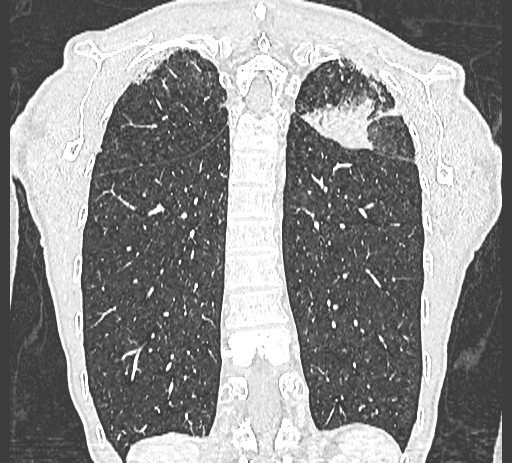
Chest CT, coronal reformat, lung window (level -600, width 1600 HU).
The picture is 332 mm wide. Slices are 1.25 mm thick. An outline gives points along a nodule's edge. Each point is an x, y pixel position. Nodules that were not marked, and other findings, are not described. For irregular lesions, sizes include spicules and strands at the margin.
There is a solid lung mass in the left upper lung, measuring about 65 x 36 mm. Outline: 302,116 321,136 330,136 345,148 373,151 374,145 367,140 367,126 373,120 401,112 396,108 373,115 376,98 343,98 337,104 314,108.